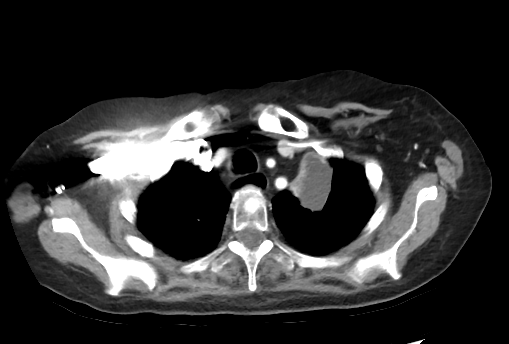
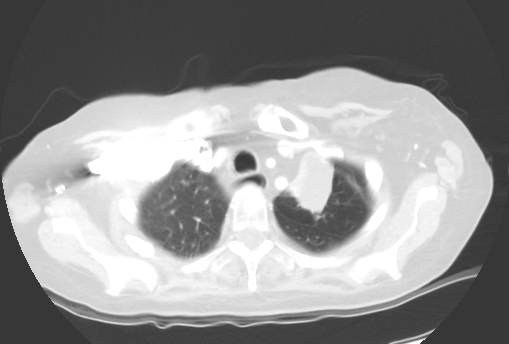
CT of the chest, contrast-enhanced, axial image, mediastinal window, then lung window.
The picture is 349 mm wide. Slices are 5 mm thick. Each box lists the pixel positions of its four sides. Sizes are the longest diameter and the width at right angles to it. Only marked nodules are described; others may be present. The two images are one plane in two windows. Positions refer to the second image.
A solid lung mass is seen in the left lung; it measures about 4.2 x 3.2 cm on this slice. It is of soft-tissue attenuation, about 30 HU. It lies within left=289, top=152, right=333, bottom=211.